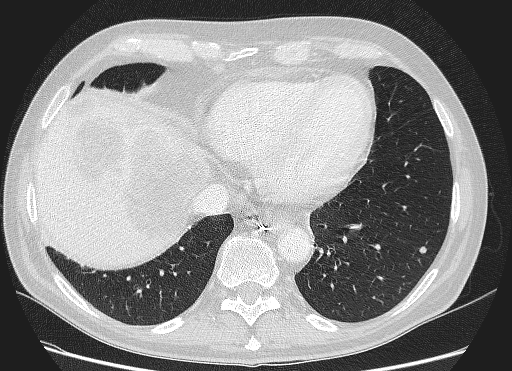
CT of the chest, whole-chest slice followed by magnified views.
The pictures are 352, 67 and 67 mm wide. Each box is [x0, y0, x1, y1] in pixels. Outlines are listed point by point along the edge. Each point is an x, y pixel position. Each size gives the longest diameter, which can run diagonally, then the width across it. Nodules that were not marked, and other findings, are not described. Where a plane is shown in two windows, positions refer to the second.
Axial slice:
A solid nodule is seen in the left lower zone, subpleural; it measures about 6 mm on this slice. Its bounding box is [419, 246, 427, 254].
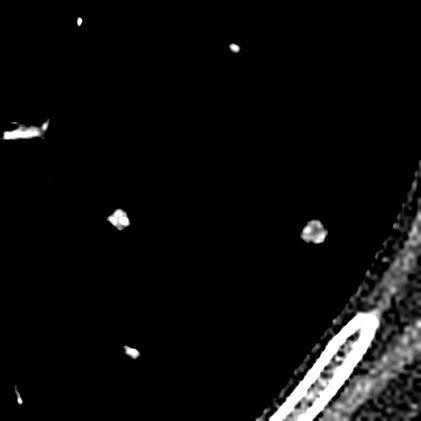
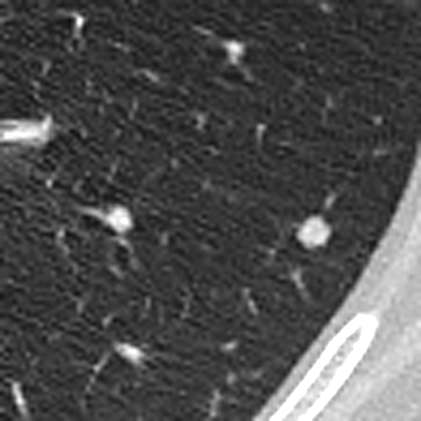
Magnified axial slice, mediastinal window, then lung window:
Solid nodule in the left lower lung, subpleural, about 6 mm. It lies about 6 mm from the chest wall pleura. Outline: 323,215 302,224 297,243 311,252 329,247 334,226.
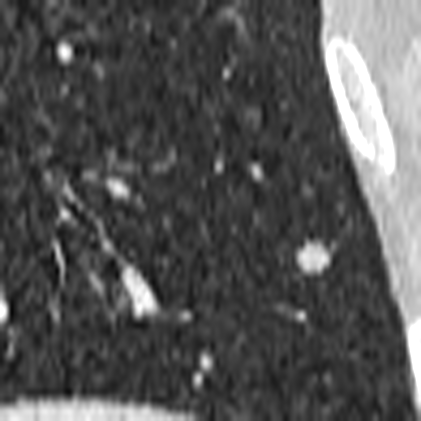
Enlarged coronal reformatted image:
This plane shows a solid nodule of about 6 mm in the lower zone of the left lung. Location on the image: [297, 242, 333, 272].
Impression: Solid nodule in the lower zone of the left lung. It measures 6 mm on its widest slice and 5 mm from top to bottom, volume about 100 mm³.